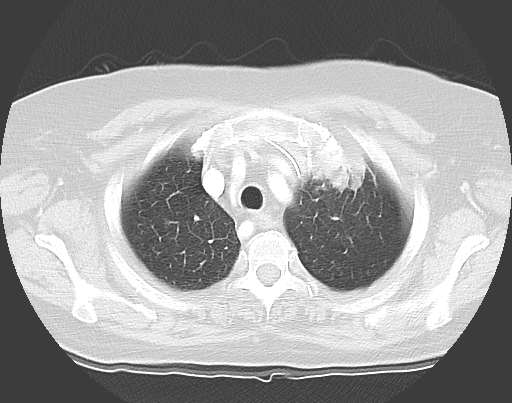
CT of the chest with intravenous contrast, five axial slices from top to bottom, lung window settings.
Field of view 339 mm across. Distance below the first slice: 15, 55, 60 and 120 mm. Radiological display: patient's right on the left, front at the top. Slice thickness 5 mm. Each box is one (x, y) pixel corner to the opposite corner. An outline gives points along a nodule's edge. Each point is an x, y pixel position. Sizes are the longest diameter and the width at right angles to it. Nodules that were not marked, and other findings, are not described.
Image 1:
There is a solid mass in the left lung, anterior, measuring about 34 x 21 mm. Its edge follows 364,165 351,163 333,164 322,169 315,178 323,182 327,181 342,191 345,189 355,190 362,184 364,180.
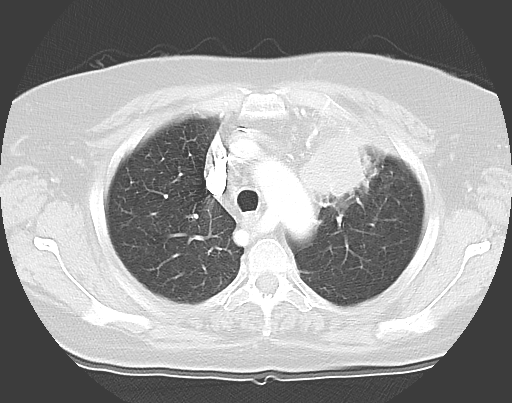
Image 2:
Solid mass in the left lung, anteriorly, about 58 x 42 mm. Its edge follows 384,153 360,142 332,138 325,141 300,170 300,178 323,205 328,205 332,195 352,195 363,186 368,189 369,179 376,173 376,163.
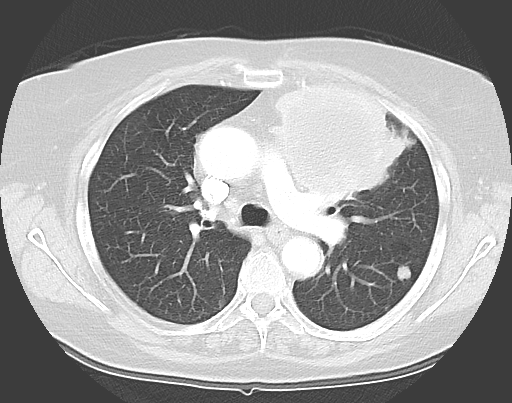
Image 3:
There are two pulmonary lesions on this slice. (1) Solid mass, 96 x 71 mm, in the left lung, anteriorly, outline 277,101 275,133 282,155 295,180 316,192 358,190 388,179 388,170 415,144 405,127 387,126 383,110 345,89 314,87 287,94. (2) 11 x 10 mm lung nodule in the left lung, peripheral, outline 399,267 397,271 398,277 401,280 409,279 411,274 409,268 406,266.
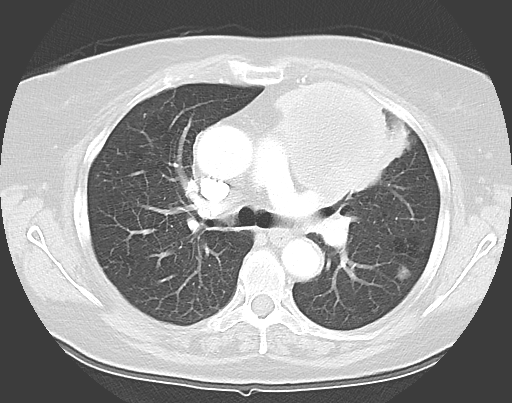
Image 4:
This slice shows two pulmonary lesions. (1) Solid mass, 94 x 80 mm, in the left lung, anteriorly, outline 323,83 286,94 276,103 279,131 300,180 319,195 321,205 333,205 374,188 387,166 408,152 400,120 353,89. (2) 10 x 9 mm lung nodule in the left lung, peripheral, within (398, 266) to (409, 279).
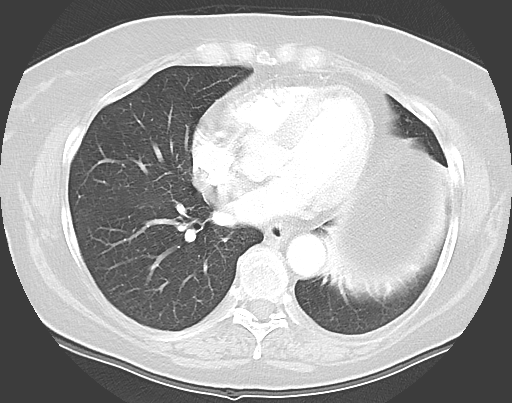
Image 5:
No marked nodule on this slice.
IMPRESSION: These slices show two lesions in the left lung.